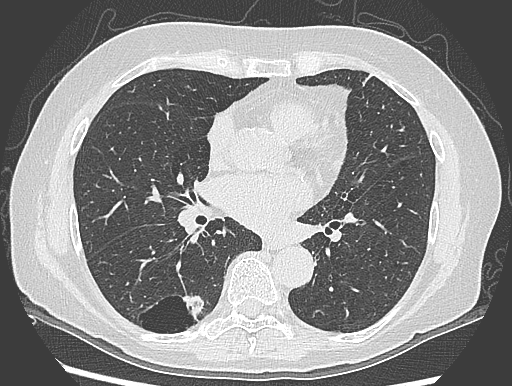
Thoracic CT, an overview slice, then enlarged views.
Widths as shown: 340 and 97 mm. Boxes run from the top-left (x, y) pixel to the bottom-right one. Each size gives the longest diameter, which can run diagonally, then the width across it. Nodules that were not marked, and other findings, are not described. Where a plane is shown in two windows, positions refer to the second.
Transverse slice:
This slice shows a solid lung nodule of about 18 by 13 mm in the right lung, posteriorly. Position: (182, 295) to (202, 322).
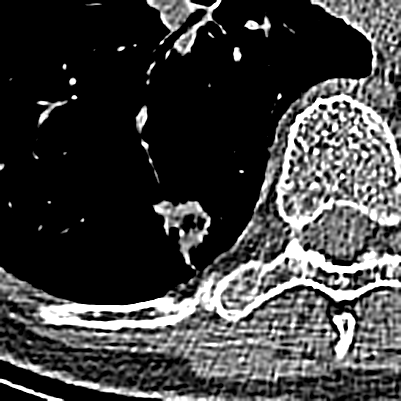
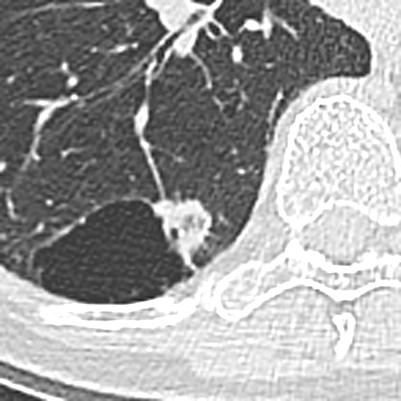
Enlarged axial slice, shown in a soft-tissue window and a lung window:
There is a solid lung nodule in the right lung, measuring about 18 by 13 mm. Its bounding box is (151, 198) to (208, 273).
Impression: Solid lung nodule in the right lung, up to 18 mm on these images.